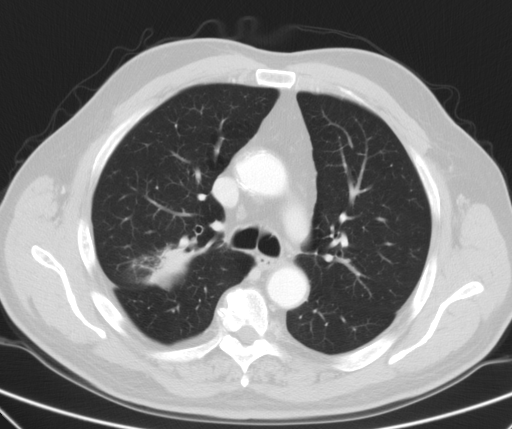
Chest CT, transverse slice, lung window.
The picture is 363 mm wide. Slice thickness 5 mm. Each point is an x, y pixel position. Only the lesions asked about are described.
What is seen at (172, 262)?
Solid mass in the right upper zone, posteriorly, surrounded by aerated lung, about 40 by 19 mm. It is of uniform soft-tissue density and hides the vessels within it.